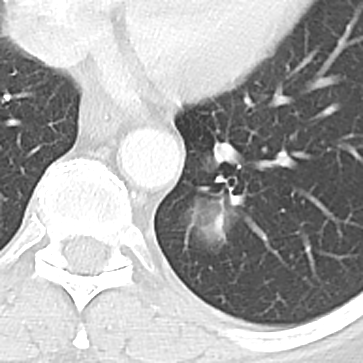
CT of the chest, series of seven magnified axial images, cranial to caudal, lung window (level -600, width 1600 HU).
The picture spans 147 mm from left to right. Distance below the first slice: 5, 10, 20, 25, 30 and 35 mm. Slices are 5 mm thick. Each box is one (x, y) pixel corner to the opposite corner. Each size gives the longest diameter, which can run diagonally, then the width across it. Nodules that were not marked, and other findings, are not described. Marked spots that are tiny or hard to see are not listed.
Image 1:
This slice shows a solid nodule of about 2.2 x 2.1 cm in the lung. It lies within (188, 197) to (240, 247).
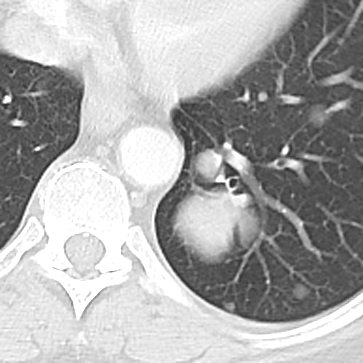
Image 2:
This slice shows at least five lesions. (1) Solid mass, 3.6 x 2.8 cm, within (171, 190) to (259, 257). (2) 0.5 x 0.4 cm nodule, within (224, 303) to (236, 311). (3) Nodule, 0.4 x 0.3 cm, away from the chest wall, within (260, 92) to (266, 102). (4) 0.8 x 0.6 cm nodule, within (292, 286) to (309, 298). (5) Nodule, 1.0 x 0.9 cm, within (308, 105) to (328, 129).
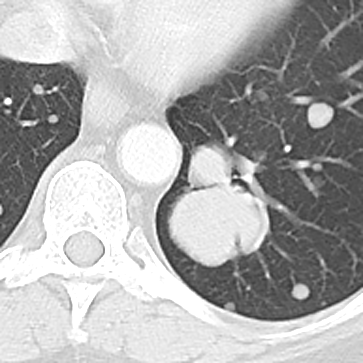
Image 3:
At least seven lesions are seen on this slice. (1) 0.4 x 0.4 cm nodule, away from the chest wall, within (4, 98) to (13, 106). (2) 0.5 x 0.4 cm nodule, surrounded by aerated lung, within (34, 85) to (42, 97). (3) 0.5 x 0.4 cm nodule, surrounded by aerated lung, within (47, 115) to (59, 123). (4) Solid mass, 5.1 x 4.1 cm, within (169, 145) to (268, 268). (5) 0.5 x 0.4 cm nodule, within (226, 303) to (236, 311). (6) 0.8 x 0.7 cm nodule, within (292, 284) to (309, 298). (7) 1.2 x 1.1 cm nodule, surrounded by aerated lung, within (307, 103) to (334, 133).
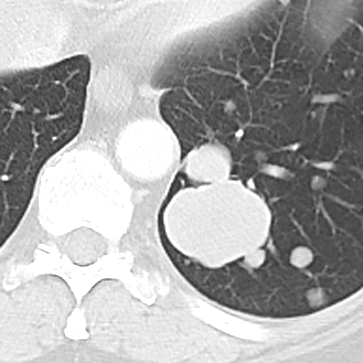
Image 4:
This slice shows five pulmonary lesions. (1) Solid mass, 5.5 x 4.4 cm, within (162, 145) to (268, 268). (2) 0.7 x 0.4 cm nodule, surrounded by aerated lung, within (224, 102) to (236, 115). (3) Nodule, 1.1 x 0.9 cm, away from the chest wall, within (288, 245) to (311, 270). (4) Nodule, 0.9 x 0.9 cm, abutting the pleura, within (307, 286) to (326, 306). (5) Nodule, 0.7 x 0.6 cm, away from the chest wall, within (312, 177) to (328, 193).
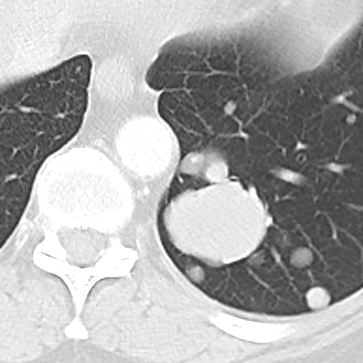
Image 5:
Five lesions are seen on this slice. (1) Solid mass, 5.3 x 4.0 cm, within (167, 150) to (274, 268). (2) Nodule, 0.7 x 0.6 cm, away from the chest wall, within (224, 102) to (238, 116). (3) 1.0 x 0.9 cm nodule, surrounded by aerated lung, within (290, 248) to (313, 269). (4) 1.0 x 1.0 cm nodule, abutting the pleura, within (307, 287) to (330, 309). (5) Nodule, 0.4 x 0.4 cm, away from the chest wall, within (350, 117) to (358, 125).
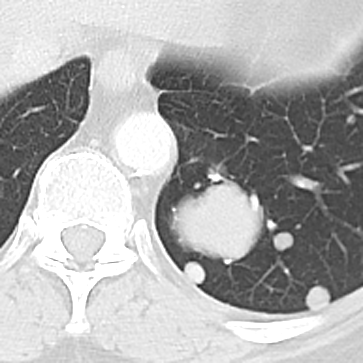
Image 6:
There are three pulmonary lesions on this slice. (1) 3.7 x 3.1 cm solid mass, within (175, 186) to (264, 260). (2) 1.0 x 0.8 cm nodule, surrounded by aerated lung, within (271, 231) to (294, 251). (3) 0.9 x 0.8 cm nodule, against the costal pleura, within (308, 288) to (328, 306).
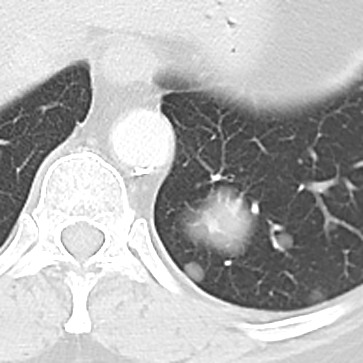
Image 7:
This slice shows two pulmonary nodules. (1) 2.9 x 2.6 cm solid nodule, within (182, 188) to (253, 257). (2) Nodule, 0.7 x 0.5 cm, within (277, 235) to (292, 247).
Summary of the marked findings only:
These slices show multiple lesions.